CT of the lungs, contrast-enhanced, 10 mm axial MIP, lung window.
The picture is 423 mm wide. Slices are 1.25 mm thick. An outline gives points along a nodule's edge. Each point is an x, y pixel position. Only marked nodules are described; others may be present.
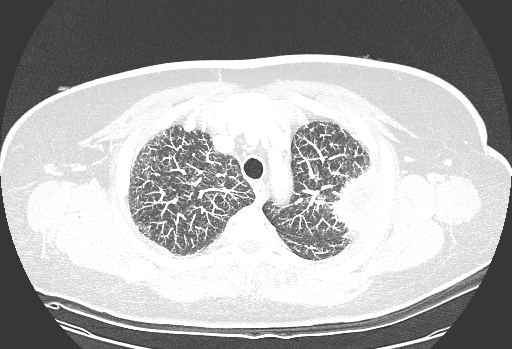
On this image: Solid mass in the left upper lobe, about 67 x 41 mm. Its edge follows 374,164 344,183 330,208 345,226 346,232 342,237 346,240 366,240 379,217 385,185 382,172.
Impression: 67 mm solid mass in the left upper lobe.